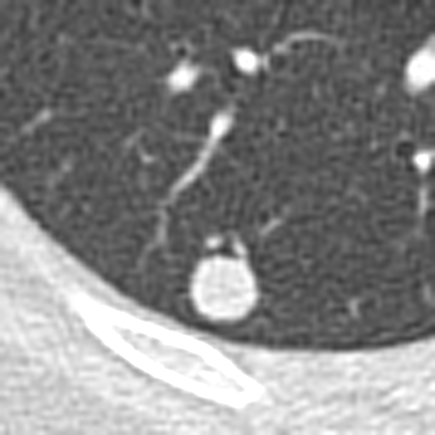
Chest CT, axial slice, magnified, lung window (level -600, width 1600 HU).
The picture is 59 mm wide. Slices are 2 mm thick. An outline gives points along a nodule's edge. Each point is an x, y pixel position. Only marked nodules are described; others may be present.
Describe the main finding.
There is a solid nodule in the lung, measuring about 1.0 x 1.0 cm.
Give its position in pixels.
Its outline runs through 209,259 196,271 196,314 212,326 236,326 263,299 258,277 235,259.